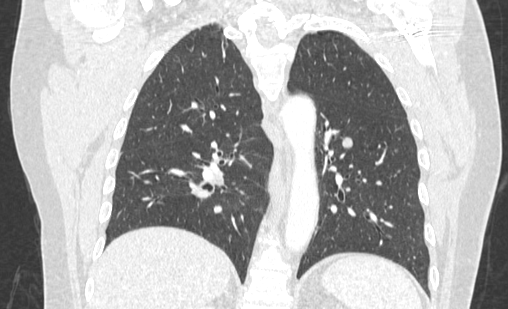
Chest CT, contrast-enhanced, coronal reformat, lung window (level -600, width 1500 HU).
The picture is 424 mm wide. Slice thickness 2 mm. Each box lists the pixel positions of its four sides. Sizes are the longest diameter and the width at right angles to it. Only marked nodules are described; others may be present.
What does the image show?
Solid nodule in the left mid zone, about 11 x 10 mm.
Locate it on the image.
Position: left=342, top=137, right=353, bottom=149.